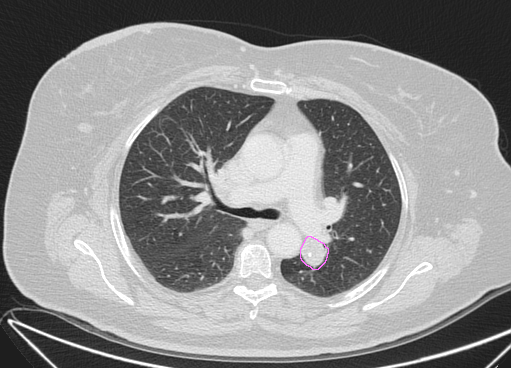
CT of the lungs, contrast-enhanced, transverse slice, lung window.
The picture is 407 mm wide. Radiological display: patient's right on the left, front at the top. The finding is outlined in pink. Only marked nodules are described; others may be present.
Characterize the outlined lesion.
Solid nodule in the left lung, posterior, about 26 by 22 mm.